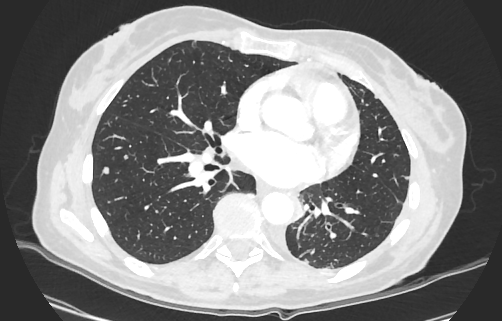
CT of the lungs with intravenous contrast, transverse slice, lung window settings.
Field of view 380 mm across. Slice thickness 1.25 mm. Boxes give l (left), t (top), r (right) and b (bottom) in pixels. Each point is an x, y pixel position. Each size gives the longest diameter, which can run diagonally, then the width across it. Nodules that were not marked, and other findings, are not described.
{"findings": "There are three pulmonary nodules on this slice. (1) 0.7 x 0.6 cm nodule in the right lung, subpleural, within l=102, t=166, r=109, b=174. (2) 0.4 x 0.4 cm nodule in the right lung, away from the chest wall, at (126, 157). (3) Nodule, 0.3 x 0.2 cm, in the right lung, posteriorly, away from the chest wall, at (157, 212).", "impression": "Multiple pulmonary nodules in the right lung, up to 0.7 cm here."}